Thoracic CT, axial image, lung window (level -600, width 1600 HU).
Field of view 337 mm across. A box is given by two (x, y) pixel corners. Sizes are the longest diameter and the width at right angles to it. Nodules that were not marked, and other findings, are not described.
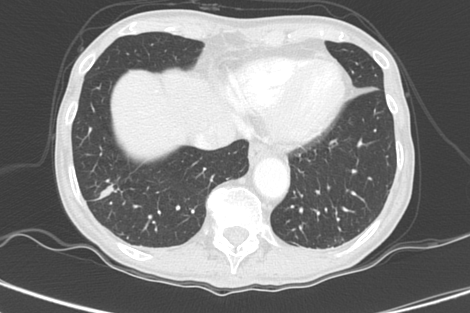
This slice shows a solid nodule of about 1.4 x 0.4 cm in the right basal zone, posteriorly. Position: (99, 185)-(112, 198).